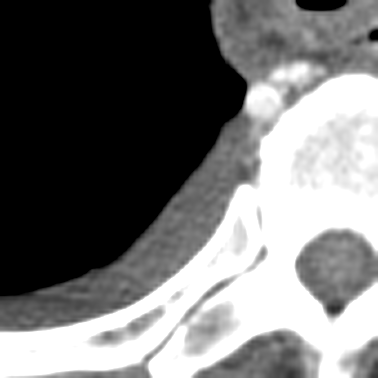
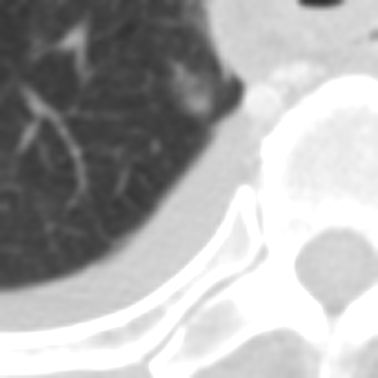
Chest CT, targeted axial image, mediastinal window, then lung window.
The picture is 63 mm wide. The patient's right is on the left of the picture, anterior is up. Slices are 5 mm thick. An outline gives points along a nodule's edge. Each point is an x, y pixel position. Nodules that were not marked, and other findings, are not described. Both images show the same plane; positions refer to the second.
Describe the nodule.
A nodule is seen in the lung; it measures about 0.8 x 0.6 cm on this slice.
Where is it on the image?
Outline: (189, 76) (178, 87) (178, 99) (188, 114) (205, 119) (217, 107) (212, 86) (202, 76).